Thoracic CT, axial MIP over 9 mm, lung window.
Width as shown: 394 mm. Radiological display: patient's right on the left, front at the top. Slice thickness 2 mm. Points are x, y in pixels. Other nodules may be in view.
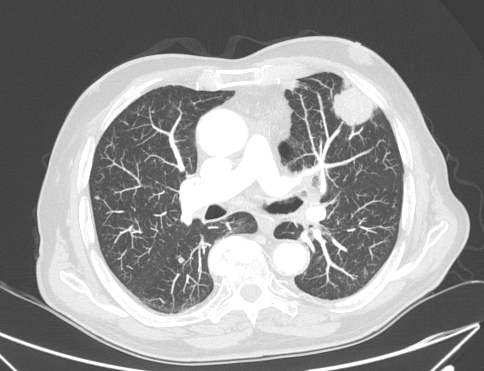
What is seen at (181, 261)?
Pulmonary nodule in the right mid zone, posteriorly, about 5 mm.
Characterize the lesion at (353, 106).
Solid mass in the mid zone of the left lung, anteriorly, about 34 x 31 mm.